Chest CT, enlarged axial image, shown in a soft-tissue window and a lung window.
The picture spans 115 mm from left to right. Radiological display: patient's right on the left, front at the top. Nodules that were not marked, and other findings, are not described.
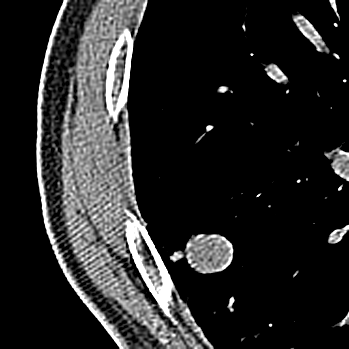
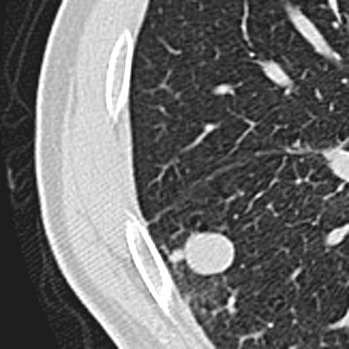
There is a solid nodule in the lung, measuring about 22 x 16 mm. It is of uniform soft-tissue density and hides the vessels within it. On the soft-tissue window it remains visible, about 50 HU.